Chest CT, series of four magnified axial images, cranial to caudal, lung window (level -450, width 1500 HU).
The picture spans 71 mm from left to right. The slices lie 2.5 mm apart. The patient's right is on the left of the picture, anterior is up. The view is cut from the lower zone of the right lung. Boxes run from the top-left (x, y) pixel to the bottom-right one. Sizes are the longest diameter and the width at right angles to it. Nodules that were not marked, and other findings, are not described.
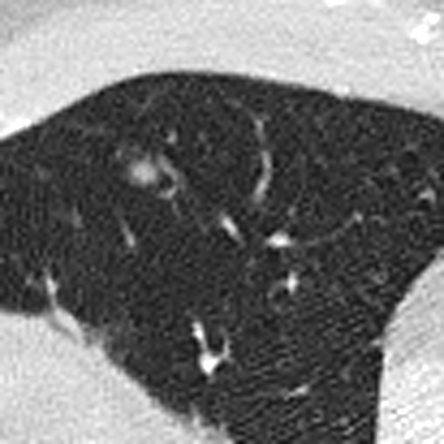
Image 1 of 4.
There is a solid lung nodule in the right lower lung, measuring about 0.5 x 0.4 cm. This slice passes near its upper edge. It lies within (130, 160) to (158, 189).
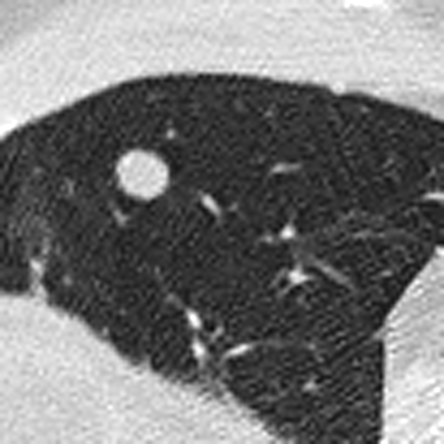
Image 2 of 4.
Solid lung nodule in the right lower zone, close to the pleura, about 0.9 x 0.7 cm. Position: (116, 155) to (167, 197).
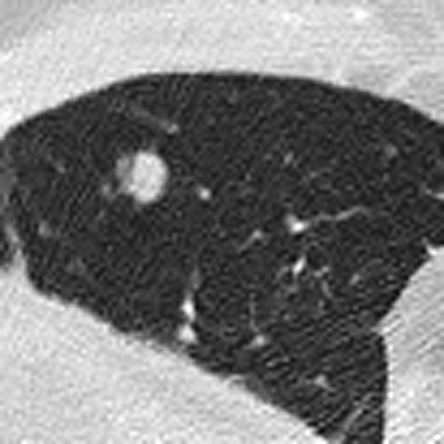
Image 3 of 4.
There is a solid lung nodule in the right lower lung, peripheral, measuring about 1.0 x 0.8 cm. Position: (121, 151) to (167, 210).
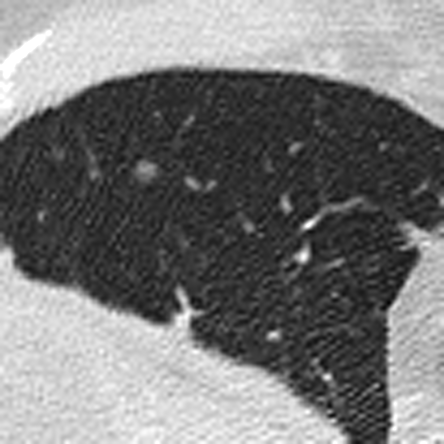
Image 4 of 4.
Solid lung nodule in the right lower lung, about 0.4 x 0.4 cm. It is larger on the slices above. It lies within (134, 159) to (158, 180).
Impression: Solid lung nodule in the lower zone of the right lung. It has a volume of about 310 mm³ and a craniocaudal extent of 9 mm.